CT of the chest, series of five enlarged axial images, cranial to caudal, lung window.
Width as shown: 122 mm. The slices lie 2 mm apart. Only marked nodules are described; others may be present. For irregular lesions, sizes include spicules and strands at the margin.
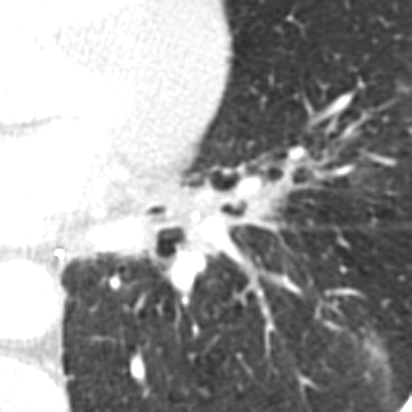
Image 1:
This slice shows a solid nodule of about 15 by 7 mm in the lung.
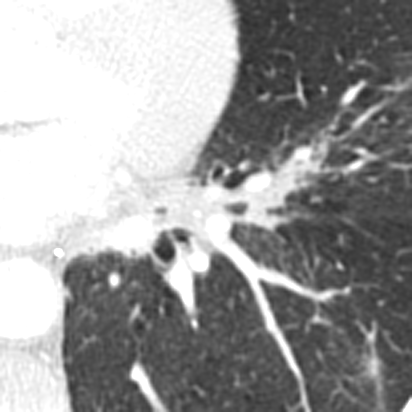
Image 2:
This slice shows a solid nodule of about 23 by 15 mm in the lung.
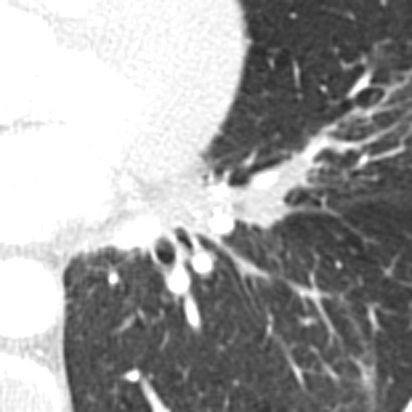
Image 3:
This slice shows a lobulated or irregular solid nodule of about 26 by 14 mm in the lung.
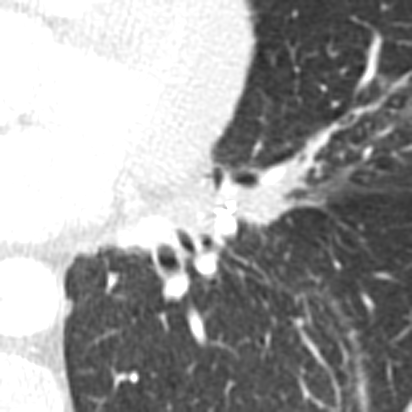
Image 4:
This slice shows a solid nodule of about 23 by 11 mm in the lung.
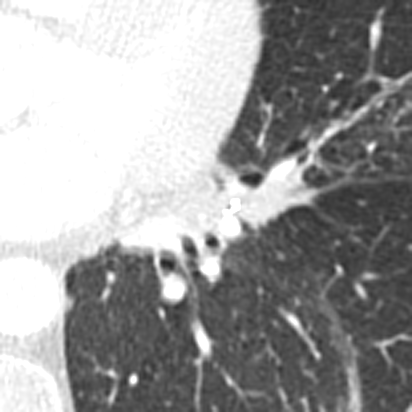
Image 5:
A solid nodule is seen in the lung; it measures about 23 by 11 mm on this slice. It is dense throughout, with no ground-glass part.
Summary: Solid nodule in the lung, up to 26 mm on these images.